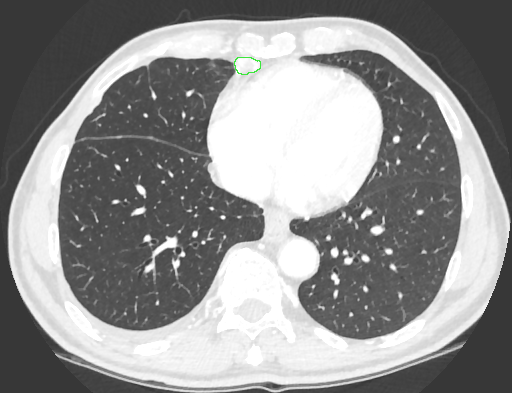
CT of the chest, contrast-enhanced, axial slice, lung window (level -600, width 1500 HU).
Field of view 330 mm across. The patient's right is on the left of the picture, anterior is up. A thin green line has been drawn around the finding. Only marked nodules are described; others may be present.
FINDINGS: A solid nodule is seen in the lung, anterior; it measures about 1.6 x 1.1 cm on this slice.